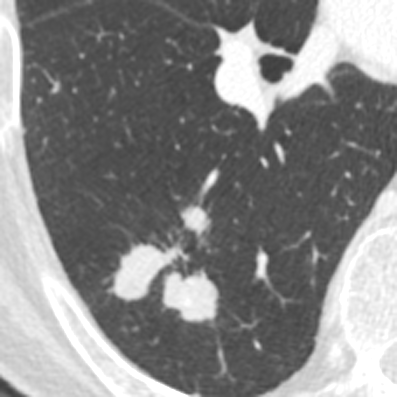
Thoracic CT, magnified transverse slice, lung window settings.
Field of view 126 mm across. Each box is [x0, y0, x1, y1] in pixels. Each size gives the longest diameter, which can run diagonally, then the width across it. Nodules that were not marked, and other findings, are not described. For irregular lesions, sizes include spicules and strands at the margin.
{"findings": "This slice shows three pulmonary nodules. (1) 2.9 x 2.1 cm solid nodule, close to the pleura, within [98, 241, 183, 303]. (2) Solid nodule, 2.0 x 1.7 cm, peripheral, within [163, 271, 219, 324]. (3) 1.1 x 0.8 cm solid nodule, peripheral, within [180, 206, 209, 236].", "impression": "Three pulmonary nodules, the largest 2.9 cm on this slice."}